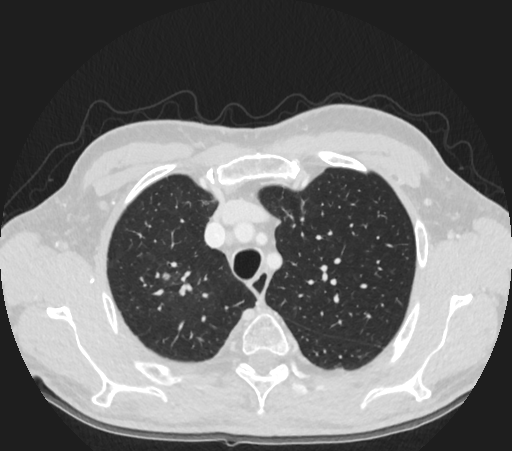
CT of the chest, contrast-enhanced, axial image, lung window settings.
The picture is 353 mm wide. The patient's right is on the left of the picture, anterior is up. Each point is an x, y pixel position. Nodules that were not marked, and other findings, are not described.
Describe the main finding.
Nodule in the upper zone of the right lung, away from the chest wall, about 5 mm.
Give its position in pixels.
Position: (166, 277).